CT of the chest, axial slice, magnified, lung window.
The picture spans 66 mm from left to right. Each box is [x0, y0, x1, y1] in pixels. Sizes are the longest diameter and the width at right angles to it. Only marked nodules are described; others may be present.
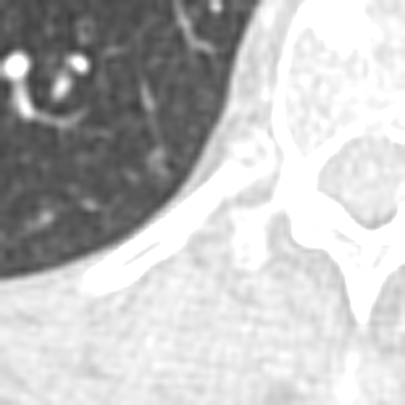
{"findings": "Nodule in the lung, about 5 mm. It is larger on the slices above.", "position": "Its bounding box is [148, 148, 167, 177]."}